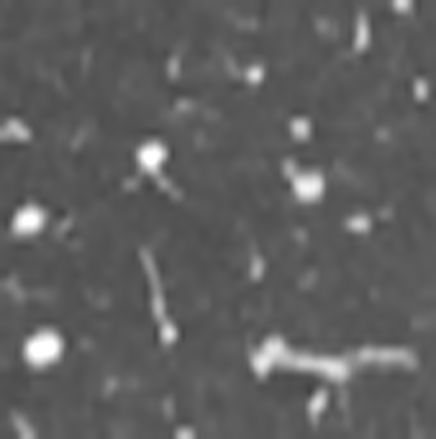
Thoracic CT, sagittal reformat, magnified, lung window.
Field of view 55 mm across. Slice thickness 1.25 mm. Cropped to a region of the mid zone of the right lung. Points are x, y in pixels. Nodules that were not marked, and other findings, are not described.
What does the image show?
There is a pulmonary nodule in the right mid lung, measuring about 5 mm.
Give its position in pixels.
Position: (309, 184).